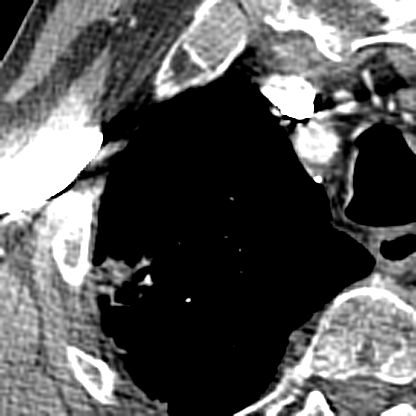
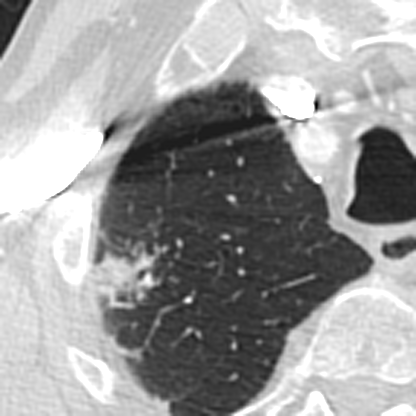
CT of the lungs, magnified axial image, mediastinal window, then lung window.
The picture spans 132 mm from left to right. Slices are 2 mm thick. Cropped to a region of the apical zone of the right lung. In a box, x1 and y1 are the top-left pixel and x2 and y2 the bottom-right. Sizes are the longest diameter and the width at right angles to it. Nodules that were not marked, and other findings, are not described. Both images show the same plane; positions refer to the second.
{"findings": "This slice shows an irregular solid nodule of about 19 x 14 mm in the right apical zone, in contact with the chest wall pleura.", "position": "It lies within x1=96 y1=251 x2=153 y2=293.", "impression": "Right apical lung: solid nodule, 19 mm."}